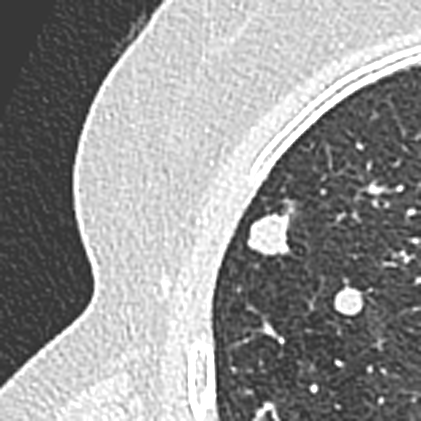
Thoracic CT, targeted transverse slice, lung window.
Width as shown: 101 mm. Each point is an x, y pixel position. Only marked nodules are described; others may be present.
Description: This slice shows two pulmonary nodules. (1) 12 x 10 mm solid nodule, subpleural, at (271, 236). (2) Nodule, 7 mm, away from the chest wall, at (351, 302).
Impression: Multiple pulmonary nodules, up to 12 mm here.